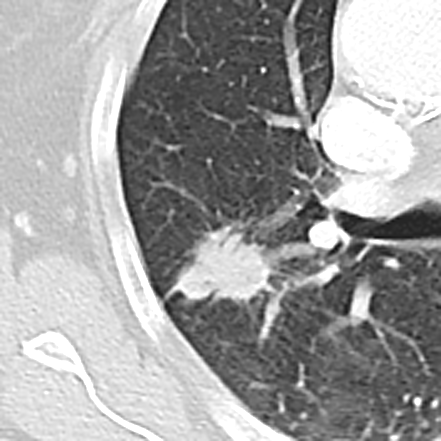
CT of the chest, axial image, magnified, lung window (level -500, width 1500 HU).
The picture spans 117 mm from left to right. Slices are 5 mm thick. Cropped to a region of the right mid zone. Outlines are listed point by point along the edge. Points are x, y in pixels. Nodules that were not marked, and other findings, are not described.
Findings: There is a solid mass in the right mid lung, measuring about 24 x 18 mm. Outline: 260,249 253,242 243,242 232,234 212,237 202,247 179,286 190,298 207,298 218,293 248,295 266,278.